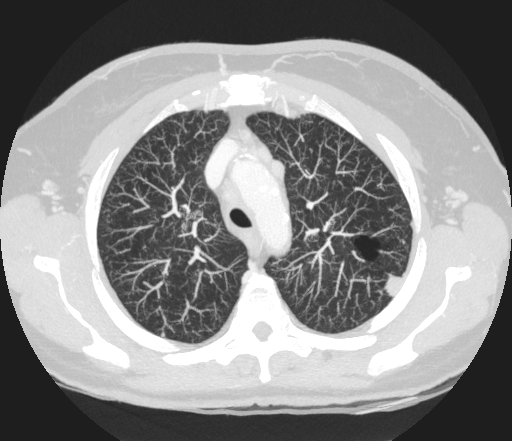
CT of the chest with intravenous contrast, axial maximum intensity projection, 12 mm slab, lung window (level -450, width 1500 HU).
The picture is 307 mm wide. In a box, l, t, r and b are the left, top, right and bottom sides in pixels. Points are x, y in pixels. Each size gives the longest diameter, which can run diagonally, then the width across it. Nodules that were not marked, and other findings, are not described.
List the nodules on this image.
Two nodules are seen on this projection. (1) 4 mm lung nodule in the upper zone of the right lung, posteriorly, at (163, 335). (2) 18 x 15 mm solid lung nodule in the left upper lung, posteriorly, within l=385, t=273, r=411, b=298.